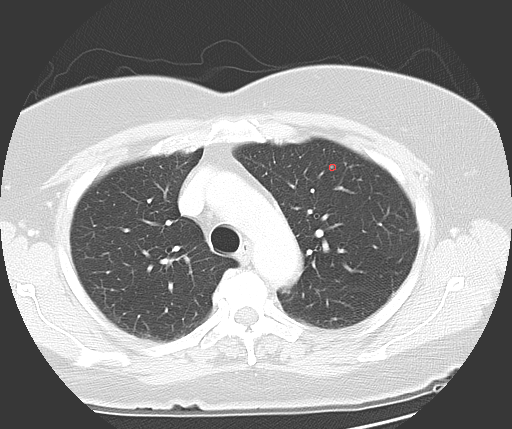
CT of the lungs with intravenous contrast, axial slice, lung window.
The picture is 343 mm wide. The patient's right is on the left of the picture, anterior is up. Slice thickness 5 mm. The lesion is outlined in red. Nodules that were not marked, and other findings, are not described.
FINDINGS: A pulmonary nodule is seen in the left upper lung, anteriorly; it measures about 0.3 x 0.3 cm on this slice.
Impression: Left upper zone: pulmonary nodule, 0.3 cm in average diameter.